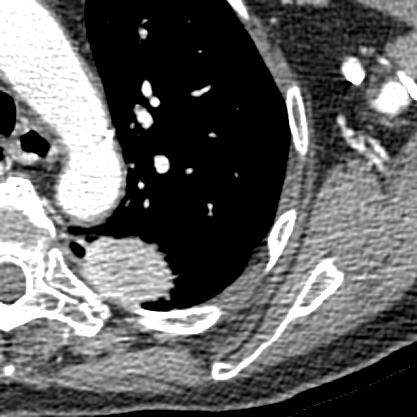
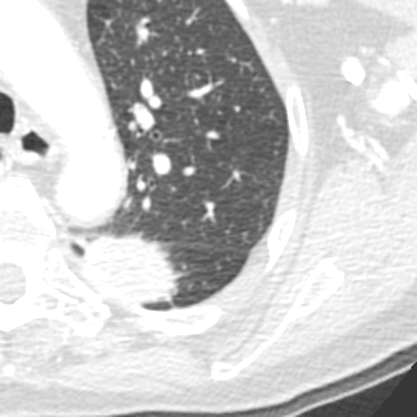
CT of the chest, magnified transverse slice, mediastinal window, then lung window.
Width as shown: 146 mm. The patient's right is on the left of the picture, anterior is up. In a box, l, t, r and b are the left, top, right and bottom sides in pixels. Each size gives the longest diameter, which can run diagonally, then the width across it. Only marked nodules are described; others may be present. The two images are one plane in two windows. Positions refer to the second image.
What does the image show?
This slice shows a solid mass of about 3.7 x 2.7 cm in the lung.
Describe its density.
It is dense throughout, with no ground-glass part.
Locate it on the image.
Location on the image: l=79, t=235, r=179, b=310.